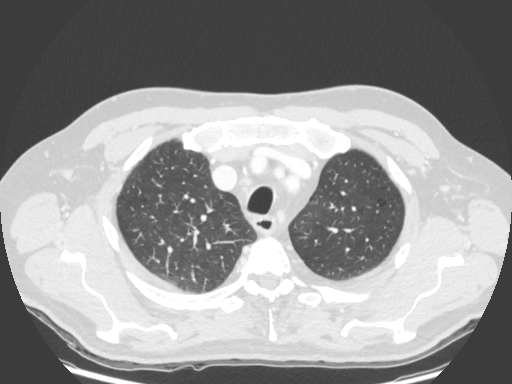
Thoracic CT, contrast-enhanced, four axial slices from top to bottom, lung window settings.
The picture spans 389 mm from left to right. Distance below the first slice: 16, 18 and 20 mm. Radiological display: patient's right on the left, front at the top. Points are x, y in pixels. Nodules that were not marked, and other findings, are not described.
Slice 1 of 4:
No nodule is recorded at this level.
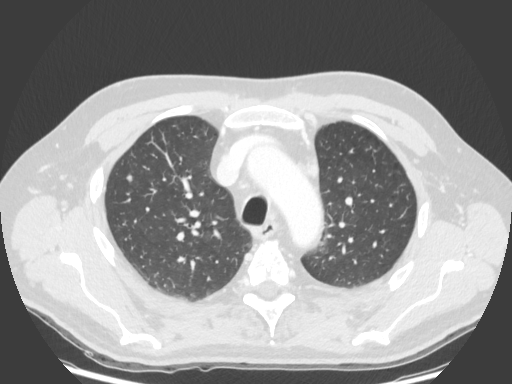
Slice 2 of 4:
This slice shows a nodule of about 4 mm in the right upper lobe, surrounded by aerated lung. Position: (129, 178).
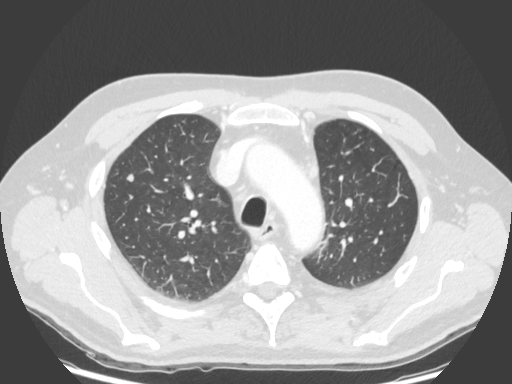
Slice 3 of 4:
Nodule in the right upper lobe, away from the chest wall, about 4 mm. Location on the image: (131, 177).
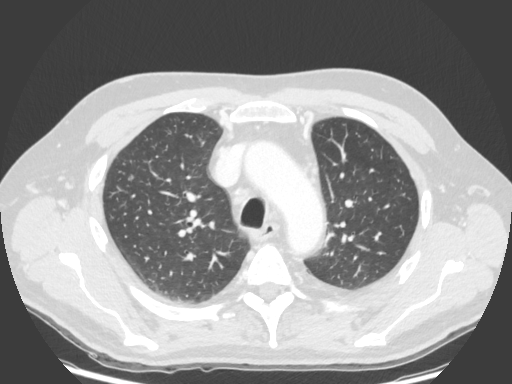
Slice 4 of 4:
There is a nodule in the right upper lobe, measuring about 3 mm. It lies at (132, 177).
Impression: Nodule in the right upper lobe. It has a volume of about 43 mm³ and a craniocaudal extent of 5 mm.